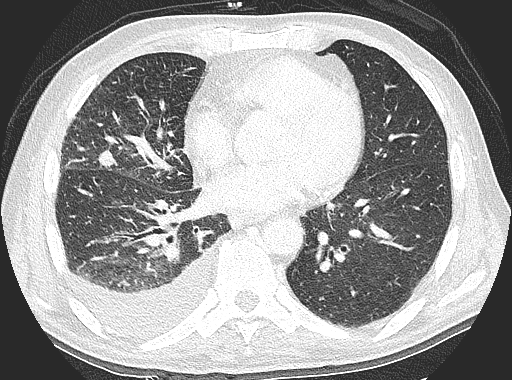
Chest CT, whole-chest slice followed by magnified views.
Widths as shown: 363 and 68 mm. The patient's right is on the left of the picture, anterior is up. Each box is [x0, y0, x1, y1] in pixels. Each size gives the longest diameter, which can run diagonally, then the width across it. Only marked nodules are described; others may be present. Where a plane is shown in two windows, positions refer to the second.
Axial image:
A solid pulmonary nodule is seen in the right lung, away from the chest wall; it measures about 13 x 11 mm on this slice. Location on the image: [99, 151, 115, 166].
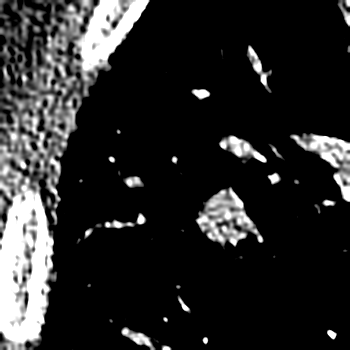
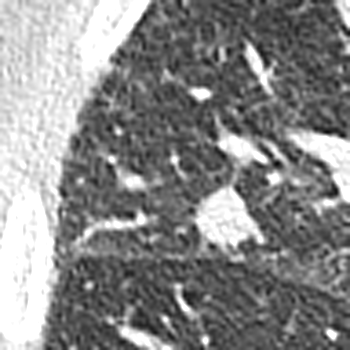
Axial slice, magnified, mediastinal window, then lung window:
The pulmonary nodule measures about 13 x 11 mm here. It is of soft-tissue attenuation, about 70 HU. Location on the image: [197, 190, 258, 247].
IMPRESSION: Solid pulmonary nodule in the right lung, up to 13 mm on these images.